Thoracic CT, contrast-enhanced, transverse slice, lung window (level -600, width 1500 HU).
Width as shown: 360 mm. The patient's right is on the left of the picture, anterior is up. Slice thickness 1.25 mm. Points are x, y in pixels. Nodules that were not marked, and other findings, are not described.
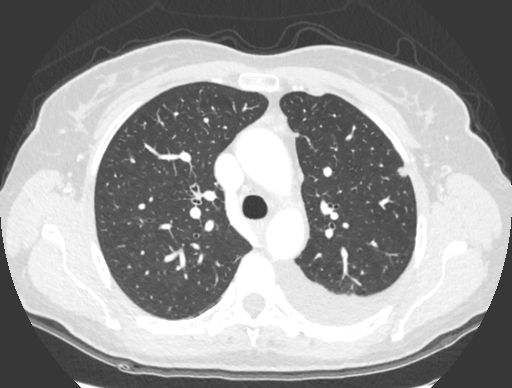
{"findings": "Two nodules are seen on this slice. (1) 3 mm pulmonary nodule in the left lung, anteriorly, at (297, 134). (2) Solid pulmonary nodule, 7 mm, in the left lung, at (404, 171).", "impression": "Multiple pulmonary nodules in the left lung, up to 7 mm here."}